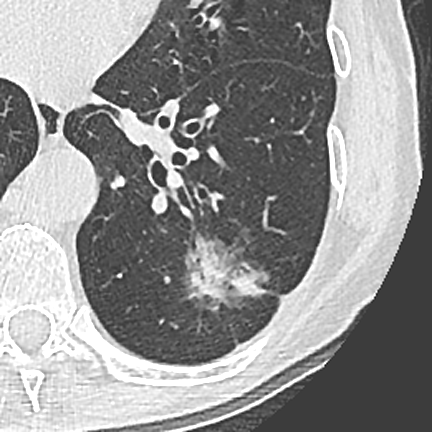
CT of the lungs, five enlarged axial slices from top to bottom, lung window settings.
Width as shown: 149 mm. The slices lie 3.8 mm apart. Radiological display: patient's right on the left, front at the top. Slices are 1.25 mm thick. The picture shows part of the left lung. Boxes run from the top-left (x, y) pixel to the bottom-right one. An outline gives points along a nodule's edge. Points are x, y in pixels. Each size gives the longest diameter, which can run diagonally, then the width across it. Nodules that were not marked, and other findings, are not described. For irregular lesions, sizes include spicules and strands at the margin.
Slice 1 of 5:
This slice shows a part-solid lung mass of about 31 x 22 mm in the left lung. It lies within (192, 234) to (269, 309).
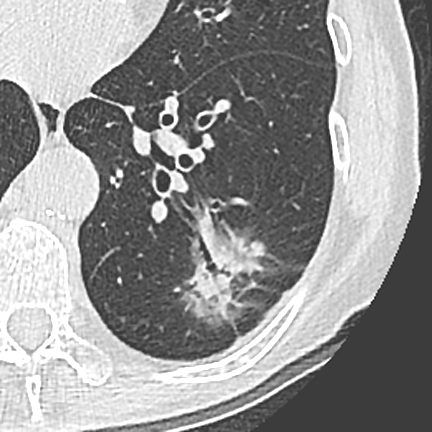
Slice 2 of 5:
About 40 x 34 mm here. Its bounding box is (180, 209) to (265, 320).
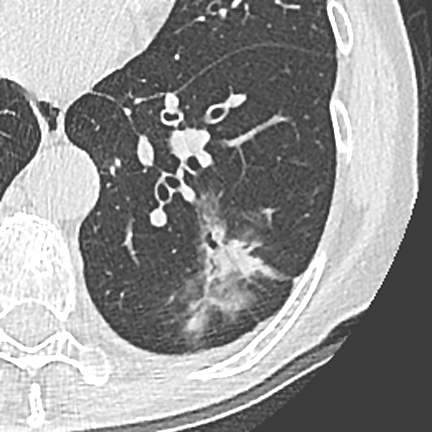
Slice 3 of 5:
About 50 x 34 mm here. A solid component lies within ground-glass opacity. Its edge follows 215,195 197,206 215,249 204,245 207,288 185,324 195,337 215,314 224,325 236,323 252,294 264,290 260,279 285,280 227,236.
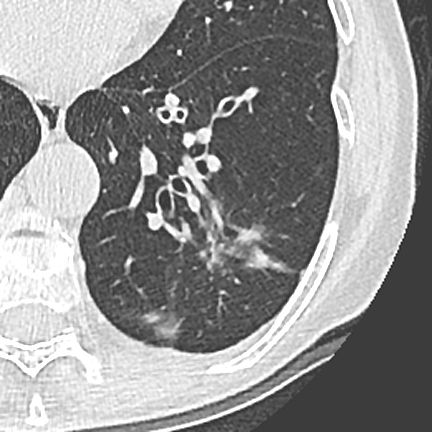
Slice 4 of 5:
It measures about 22 x 13 mm on this slice. It is larger on the slices above. Its outline runs through 225,252 236,259 245,256 247,266 252,269 285,273 281,263 270,260 259,247 261,237 255,230 241,230 238,239 234,241 239,247 229,248.
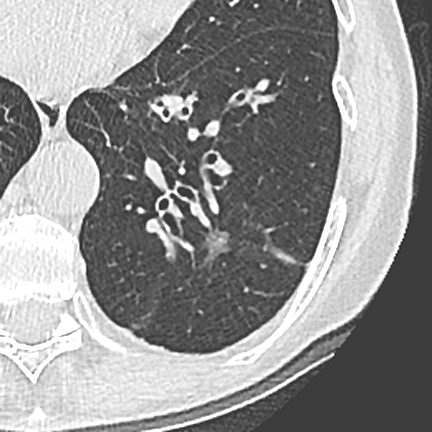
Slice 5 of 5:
The lung mass measures about 13 x 10 mm here. This slice passes near its lower edge. It lies within (207, 230) to (231, 262).
Summary: Part-solid lung mass in the left lung, up to 50 mm on these images.